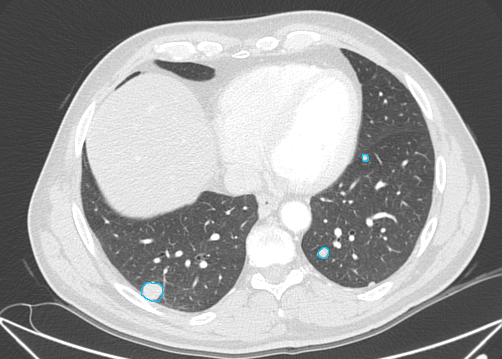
CT of the lungs, axial image, lung window.
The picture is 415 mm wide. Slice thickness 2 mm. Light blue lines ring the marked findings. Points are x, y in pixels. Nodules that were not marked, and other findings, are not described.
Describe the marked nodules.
Three nodules are seen on this slice. (1) 17 x 17 mm solid lung nodule in the right lower lobe, posterior, abutting the pleura, at (152, 291). (2) 8 mm lung nodule in the left lower lung, posteriorly, at (323, 253). (3) 5 mm lung nodule in the lower zone of the left lung, at (365, 158).